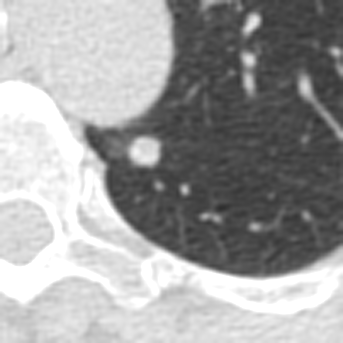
CT of the chest, targeted transverse slice, lung window.
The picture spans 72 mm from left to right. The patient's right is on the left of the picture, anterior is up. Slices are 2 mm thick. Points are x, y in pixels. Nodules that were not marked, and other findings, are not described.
Findings: This slice shows a solid nodule of about 0.6 x 0.6 cm in the lung. Location on the image: (146, 152).
IMPRESSION: Solid nodule in the lung, 0.6 cm in average diameter.